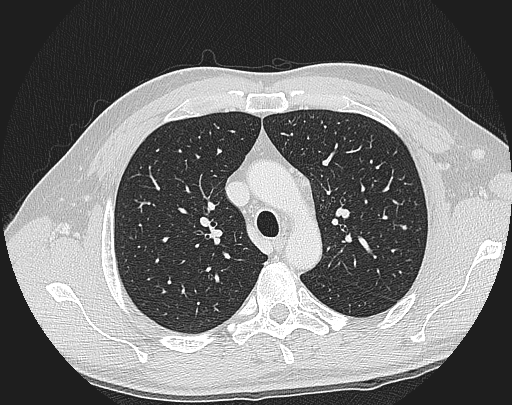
CT of the lungs, transverse slice, lung window settings.
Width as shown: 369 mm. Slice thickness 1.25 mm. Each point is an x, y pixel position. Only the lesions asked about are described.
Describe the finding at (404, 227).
Nodule in the left upper zone, surrounded by aerated lung, about 3 mm.